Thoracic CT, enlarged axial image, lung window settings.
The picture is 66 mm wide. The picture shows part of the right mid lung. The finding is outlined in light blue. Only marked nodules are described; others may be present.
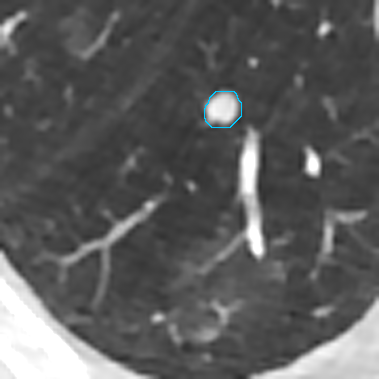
- Findings: A solid lung nodule is seen in the right mid zone, surrounded by aerated lung; it measures about 7 mm on this slice.
- Impression: Solid lung nodule in the right mid lung, 7 mm.